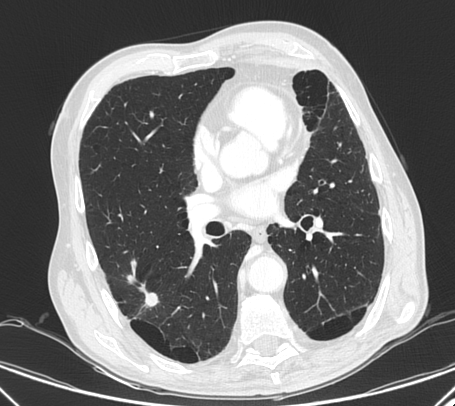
CT of the chest, contrast-enhanced, an overview slice, then enlarged views.
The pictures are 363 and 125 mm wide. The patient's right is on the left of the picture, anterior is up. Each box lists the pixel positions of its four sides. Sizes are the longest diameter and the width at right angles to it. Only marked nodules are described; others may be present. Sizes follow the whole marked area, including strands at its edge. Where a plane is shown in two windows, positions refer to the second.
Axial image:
This slice shows at least two nodules. (1) Irregular nodule or cluster of touching nodules, 21 by 9 mm, in the mid zone of the right lung, posteriorly, within left=127, top=259, right=137, bottom=284. (2) Cluster of touching nodules or irregular nodule, 23 by 12 mm, in the right mid lung, posterior, within left=138, top=283, right=159, bottom=307.
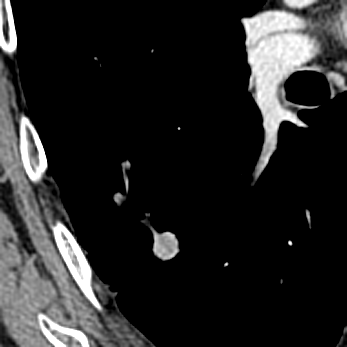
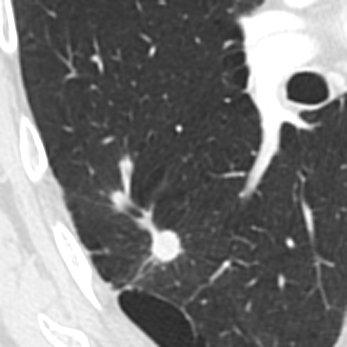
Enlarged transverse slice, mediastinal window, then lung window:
At least two nodules are seen on this slice. (1) Cluster of touching nodules or irregular nodule, 21 by 9 mm, in the mid zone of the right lung, within left=111, top=156, right=135, bottom=213. (2) Cluster of touching nodules or irregular nodule, 23 by 12 mm, in the mid zone of the right lung, within left=136, top=209, right=184, bottom=264.
Summary: These slices show multiple nodules in the right lung.